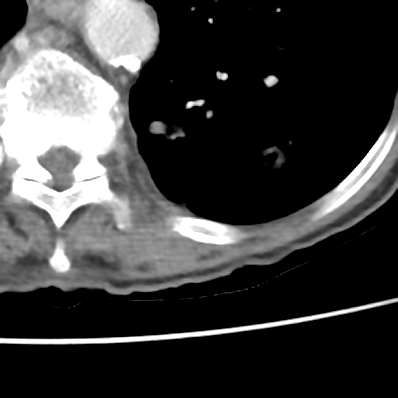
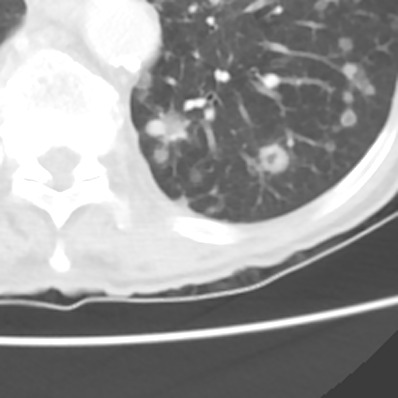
Chest CT, targeted axial slice, mediastinal window, then lung window.
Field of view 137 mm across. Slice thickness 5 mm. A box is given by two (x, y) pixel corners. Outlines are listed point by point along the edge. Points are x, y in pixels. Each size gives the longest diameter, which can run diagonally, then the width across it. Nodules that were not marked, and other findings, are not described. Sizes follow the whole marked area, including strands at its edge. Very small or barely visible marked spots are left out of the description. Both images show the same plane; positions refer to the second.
FINDINGS: This slice shows at least eight nodules. (1) 19 by 14 mm irregular nodule or cluster of touching nodules, within (146, 111)-(189, 164). (2) 4 mm lung nodule, within (177, 197)-(187, 207). (3) 6 by 4 mm lung nodule, subpleural, within (188, 167)-(200, 184). (4) Lung nodule, 12 by 12 mm, within (261, 143)-(289, 174). (5) Lung nodule, 4 mm, within (325, 140)-(335, 151). (6) 6 mm lung nodule, surrounded by aerated lung, within (340, 38)-(352, 55). (7) 13 by 6 mm cluster of touching nodules or irregular nodule, subpleural, outline (359, 113) (349, 108) (336, 124) (325, 130) (337, 132) (340, 123) (350, 127) (357, 123). (8) 14 by 13 mm irregular nodule or cluster of touching nodules, peripheral, within (342, 62)-(374, 102).
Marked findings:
Multiple pulmonary nodules, up to 19 mm here.